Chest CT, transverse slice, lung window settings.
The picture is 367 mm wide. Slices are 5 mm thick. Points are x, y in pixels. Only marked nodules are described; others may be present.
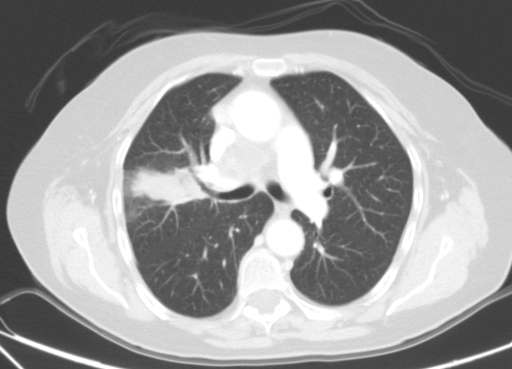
Findings: This slice shows a solid mass of about 52 by 26 mm in the right mid zone, abutting the pleura. It is of uniform soft-tissue density and hides the vessels within it. Location on the image: (177, 189).
Conclusion: Right mid zone: solid mass, 52 mm.